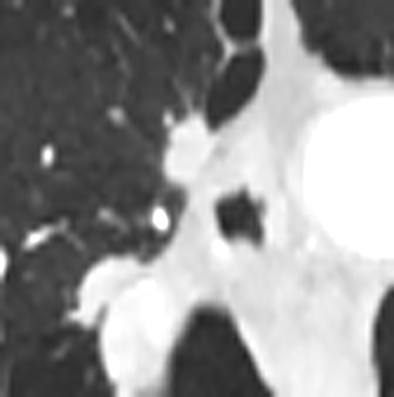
Thoracic CT, coronal reformatted image, magnified, lung window (level -550, width 1400 HU).
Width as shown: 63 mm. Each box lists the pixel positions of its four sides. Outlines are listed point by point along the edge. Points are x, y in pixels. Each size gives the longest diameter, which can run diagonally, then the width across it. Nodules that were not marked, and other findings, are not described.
Two nodules are seen on this plane. (1) 1.2 x 0.6 cm solid nodule, outline (127, 257) (111, 257) (90, 268) (80, 317) (104, 310) (122, 282) (133, 277). (2) 1.2 x 0.7 cm solid nodule, within left=164, top=117, right=214, bottom=186.